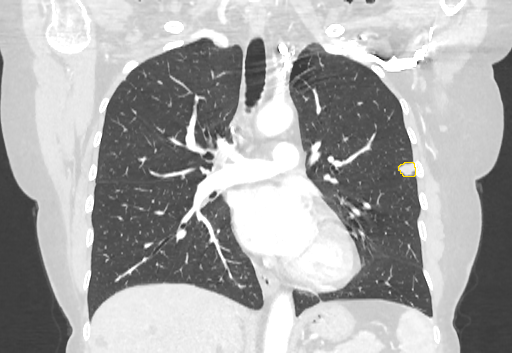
CT of the lungs, contrast-enhanced, coronal reconstruction, lung window.
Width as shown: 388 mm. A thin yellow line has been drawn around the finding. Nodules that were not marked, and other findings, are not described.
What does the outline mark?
There is a solid pulmonary nodule in the left mid lung, measuring about 13 x 11 mm.